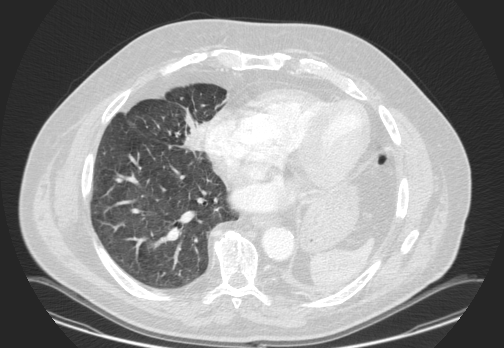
CT of the lungs, contrast-enhanced, axial slice, lung window (level -500, width 1500 HU).
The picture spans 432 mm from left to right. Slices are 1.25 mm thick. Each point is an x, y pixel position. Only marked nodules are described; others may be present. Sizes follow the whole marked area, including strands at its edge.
- Findings: This slice shows a solid mass of about 40 by 26 mm in the lung, anterior.
- Position: (195, 141).